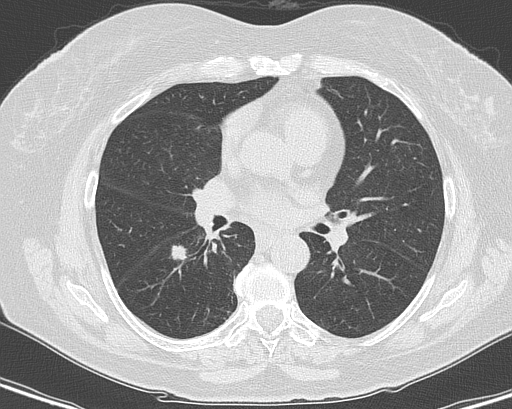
CT of the chest, an overview slice, then enlarged views.
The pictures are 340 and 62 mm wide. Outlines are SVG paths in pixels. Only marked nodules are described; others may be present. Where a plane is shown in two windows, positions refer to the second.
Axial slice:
This slice shows a solid nodule of about 12 by 12 mm in the right mid lung, surrounded by aerated lung. Its edge follows M179 244L173 246V260H184L187 257L186 249Z.
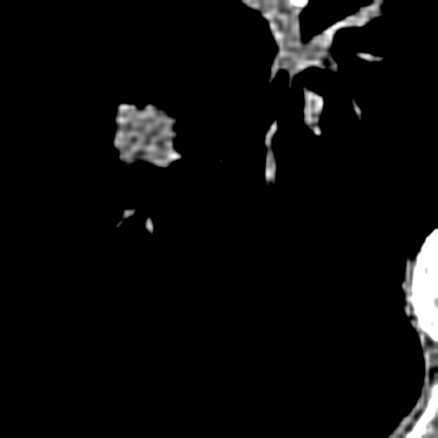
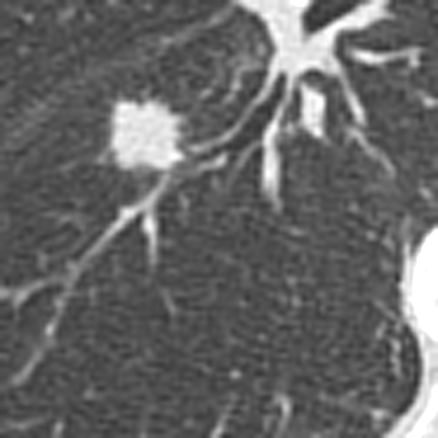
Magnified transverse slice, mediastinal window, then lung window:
This slice shows a solid nodule of about 12 by 12 mm in the lung, surrounded by aerated lung. Its outline runs through M167 104L146 96L118 106L117 171L171 173L186 159L182 119Z.
Impression: Solid nodule in the right mid zone, up to 12 mm on these images.